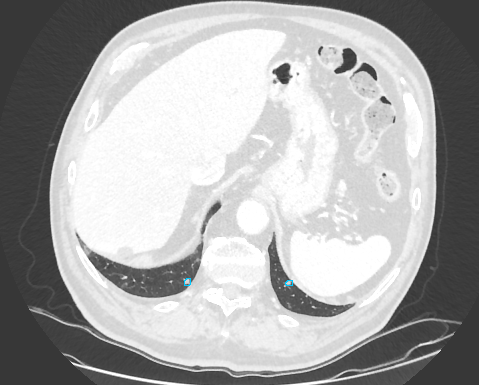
Chest CT, axial slice, lung window settings.
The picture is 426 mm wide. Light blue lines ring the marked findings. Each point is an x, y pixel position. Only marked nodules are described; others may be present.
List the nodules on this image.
This slice shows two pulmonary nodules. (1) 6 by 4 mm nodule in the lower zone of the right lung, at (187, 282). (2) 5 mm nodule in the left lower zone, at (289, 282).